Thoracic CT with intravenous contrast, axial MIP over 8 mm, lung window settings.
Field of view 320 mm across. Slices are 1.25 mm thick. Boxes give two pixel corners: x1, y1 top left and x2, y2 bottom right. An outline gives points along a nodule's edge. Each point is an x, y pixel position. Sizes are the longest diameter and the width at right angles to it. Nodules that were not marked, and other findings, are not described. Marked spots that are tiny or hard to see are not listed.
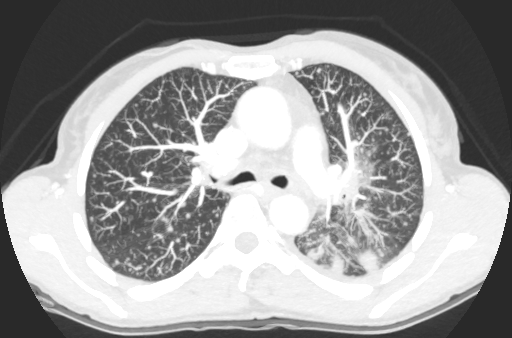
At least six nodules are seen on this projection. (1) Nodule, 4 x 2 mm, in the right lung, at (92, 218). (2) 5 mm nodule in the right lung, posterior, within x1=166 y1=225 x2=173 y2=232. (3) 4 mm nodule in the right lung, at (188, 215). (4) Lesion, 13 x 10 mm, in the left lung, posteriorly, outline 321,244 319,244 316,249 310,249 307,257 315,262 322,260 321,259 325,253 325,249. (5) 15 x 12 mm lesion in the left lung, posterior, outline 333,254 330,259 331,263 328,269 336,273 347,273 344,271 348,267 343,266 344,260 338,254. (6) Lesion, 17 x 15 mm, in the left lung, posteriorly, within x1=357 y1=246 x2=380 y2=273.